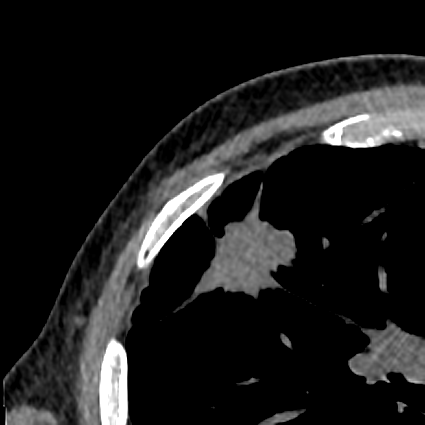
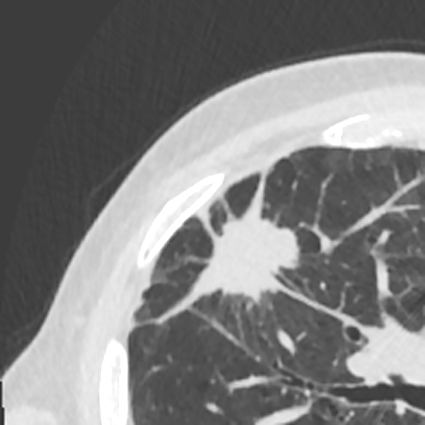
Chest CT, magnified axial image, shown in a soft-tissue window and a lung window.
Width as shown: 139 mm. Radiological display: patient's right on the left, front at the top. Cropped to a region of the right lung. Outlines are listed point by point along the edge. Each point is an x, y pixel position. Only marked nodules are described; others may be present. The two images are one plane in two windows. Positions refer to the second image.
On this image: This slice shows a solid mass of about 41 by 28 mm in the right lung. It is of uniform soft-tissue density and hides the vessels within it. Its outline runs through 262,201 227,221 191,302 215,293 262,302 283,288 278,275 282,267 297,269 293,234 263,218.
IMPRESSION: 41 mm solid mass in the right lung.